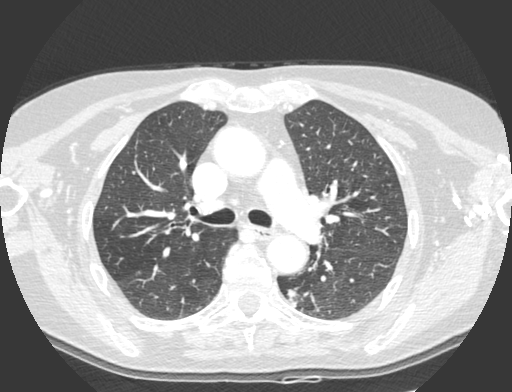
CT of the lungs with intravenous contrast, axial slice, lung window (level -600, width 1500 HU).
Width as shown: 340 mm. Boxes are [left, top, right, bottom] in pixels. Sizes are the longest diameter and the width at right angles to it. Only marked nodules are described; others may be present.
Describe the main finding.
There is a cluster of touching nodules or irregular nodule in the left lung, posterior, measuring about 14 x 6 mm.
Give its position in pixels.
Position: [288, 289, 297, 308].